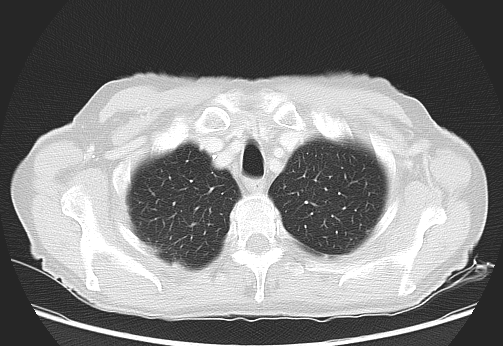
CT of the lungs, series of seven axial images, cranial to caudal, lung window settings.
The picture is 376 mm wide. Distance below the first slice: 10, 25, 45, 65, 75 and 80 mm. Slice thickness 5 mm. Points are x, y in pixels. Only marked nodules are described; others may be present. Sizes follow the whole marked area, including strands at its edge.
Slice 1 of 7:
Three nodules are seen on this slice. (1) 13 by 8 mm nodule in the right upper lung, posterior, against the costal pleura, at (155, 250). (2) Nodule, 10 by 5 mm, in the upper zone of the right lung, posteriorly, abutting the pleura, at (178, 266). (3) 4 mm nodule in the left upper zone, posteriorly, in contact with the chest wall pleura, at (327, 257).
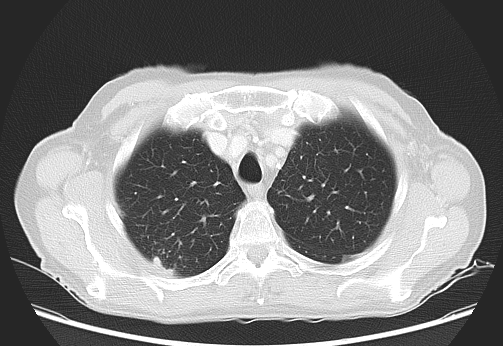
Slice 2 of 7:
This slice shows an irregular nodule or cluster of touching nodules of about 18 by 6 mm in the right upper lung, posterior. It lies at (156, 261).
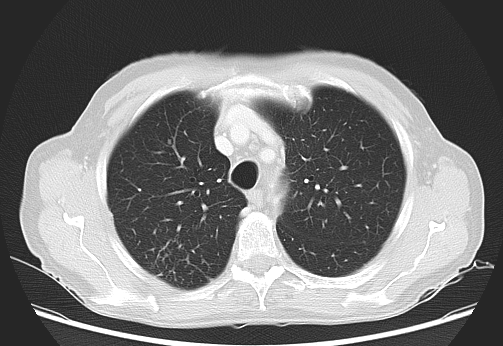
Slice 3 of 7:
Nodule in the upper zone of the right lung, anterior, surrounded by aerated lung, about 4 mm. It lies at (169, 141).
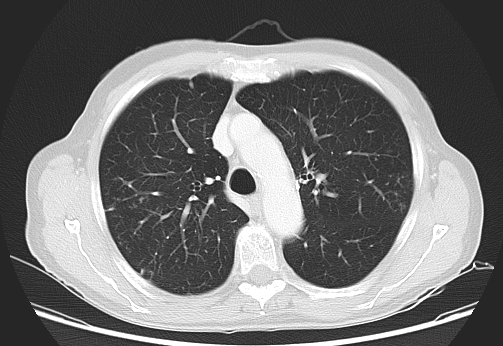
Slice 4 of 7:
This slice shows two pulmonary nodules. (1) 4 mm nodule in the right upper lung, posterior, against the costal pleura, at (142, 271). (2) 6 by 4 mm nodule in the upper zone of the right lung, anterior, peripheral, at (191, 84).
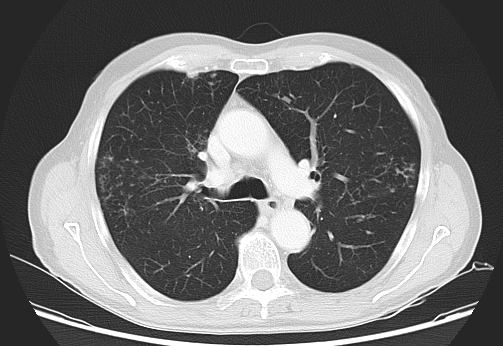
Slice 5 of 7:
Seven nodules are seen on this slice. (1) 4 mm nodule in the right upper lung, subpleural, at (104, 158). (2) Nodule, 5 mm, in the upper zone of the right lung, subpleural, at (110, 157). (3) 9 by 5 mm nodule in the right lung, anterior, at (193, 76). (4) Nodule, 4 mm, in the right lung, anteriorly, subpleural, at (209, 83). (5) 6 by 3 mm nodule in the right lung, anteriorly, peripheral, at (213, 76). (6) Nodule, 7 by 4 mm, in the left lung, anteriorly, away from the chest wall, at (285, 98). (7) 5 mm nodule in the left upper lung, away from the chest wall, at (393, 190).
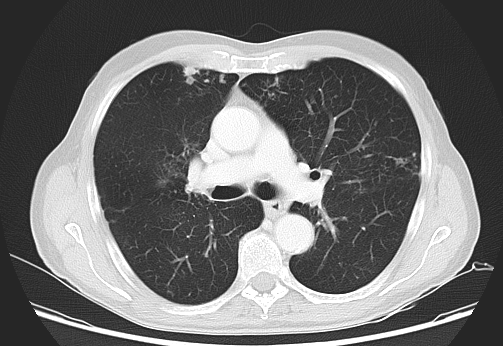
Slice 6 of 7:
This slice shows at least six nodules. (1) 14 by 12 mm nodule in the right lung, anterior, at (188, 72). (2) Nodule, 4 mm, in the right lung, anteriorly, at (207, 72). (3) Nodule, 5 by 3 mm, in the right lung, anteriorly, at (206, 80). (4) Nodule, 7 mm, in the right lung, anterior, at (221, 76). (5) Irregular nodule or cluster of touching nodules, 11 by 9 mm, in the left lung, subpleural, at (399, 160). (6) Nodule, 4 mm, in the left lung, peripheral, at (415, 153).
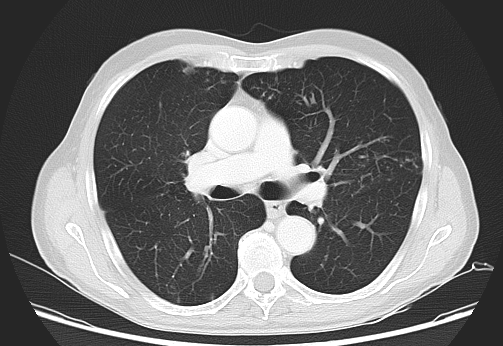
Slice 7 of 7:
Three nodules are seen on this slice. (1) 9 by 7 mm nodule in the right lung, anteriorly, at (189, 70). (2) Nodule, 3 mm, in the right lung, anterior, at (207, 71). (3) Nodule, 4 mm, in the right lung, anteriorly, at (207, 79).
Summary: These slices show multiple nodules in both lungs.